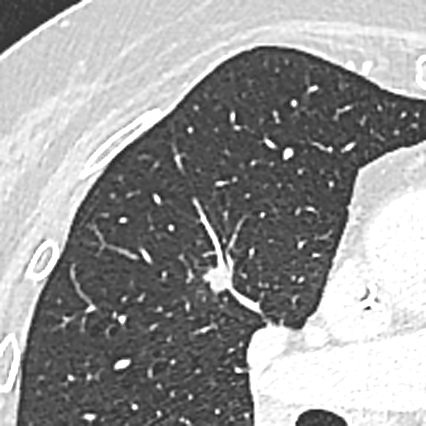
Chest CT, enlarged axial slice, lung window settings.
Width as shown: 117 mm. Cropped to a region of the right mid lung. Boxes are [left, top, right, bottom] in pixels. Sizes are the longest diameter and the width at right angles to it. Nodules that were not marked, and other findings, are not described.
{"findings": "This slice shows a solid nodule of about 0.8 x 0.7 cm in the right mid zone.", "position": "It lies within [206, 266, 229, 294]."}